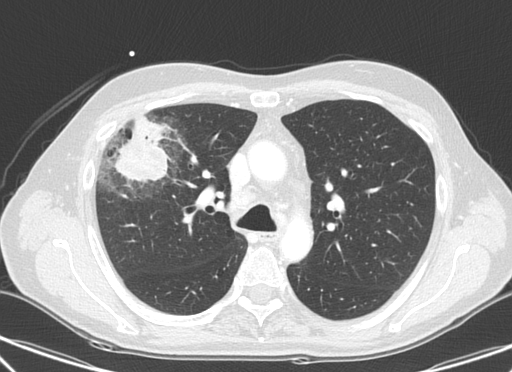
Chest CT with intravenous contrast, an overview slice, then enlarged views.
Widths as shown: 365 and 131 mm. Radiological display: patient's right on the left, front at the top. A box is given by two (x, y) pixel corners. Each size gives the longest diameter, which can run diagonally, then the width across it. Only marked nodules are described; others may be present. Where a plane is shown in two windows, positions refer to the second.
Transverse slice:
There is a solid mass in the right upper lobe, anteriorly, measuring about 47 x 44 mm. Location on the image: (115, 117)-(166, 179).
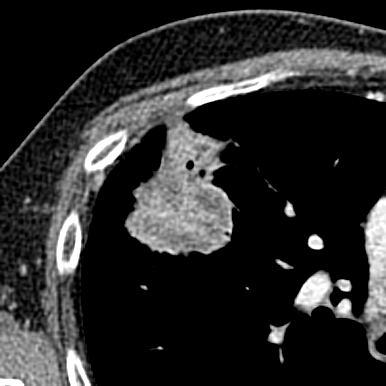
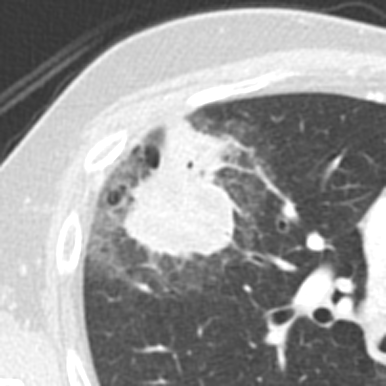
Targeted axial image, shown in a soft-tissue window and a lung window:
About 47 x 44 mm here. On the soft-tissue window it remains visible, about 60 HU. It lies within (124, 122)-(232, 253).
Impression: Solid mass in the right upper lobe, up to 47 mm on these images. A lung mass over 3 cm is treated as cancer until proven otherwise and usually needs PET/CT and tissue sampling.